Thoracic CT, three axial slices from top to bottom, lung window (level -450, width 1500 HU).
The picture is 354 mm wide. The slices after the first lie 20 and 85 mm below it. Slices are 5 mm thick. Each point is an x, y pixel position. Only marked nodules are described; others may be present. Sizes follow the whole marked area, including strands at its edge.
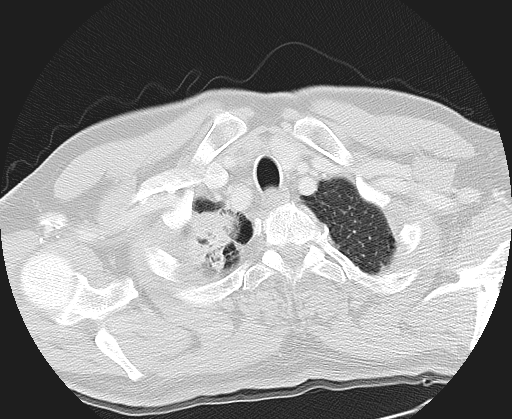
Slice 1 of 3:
There is a solid mass in the right apical lung, measuring about 4.5 x 3.8 cm. Position: (210, 232).
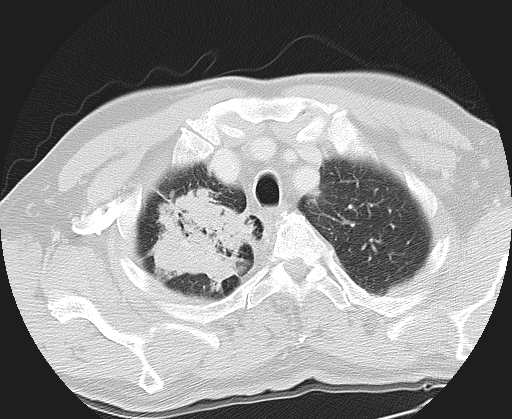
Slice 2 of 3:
It measures about 8.0 x 7.7 cm on this slice. Location on the image: (198, 235).
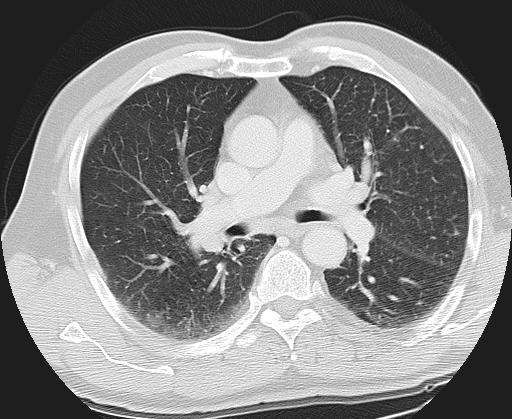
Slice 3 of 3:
No nodule is marked on this slice.
IMPRESSION: Solid mass in the apical zone of the right lung, up to 8.0 cm on these images.